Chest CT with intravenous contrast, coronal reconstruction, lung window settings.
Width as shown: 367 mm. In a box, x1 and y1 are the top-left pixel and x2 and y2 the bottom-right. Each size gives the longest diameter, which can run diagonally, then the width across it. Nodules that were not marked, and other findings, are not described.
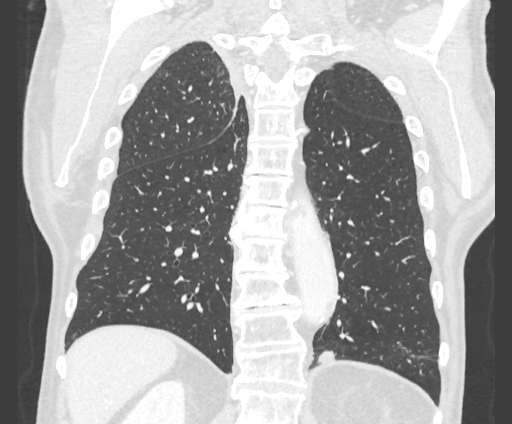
Solid pulmonary nodule in the left basal zone, about 12 by 10 mm. It is of uniform soft-tissue density and hides the vessels within it. Location on the image: x1=319 y1=350 x2=335 y2=361.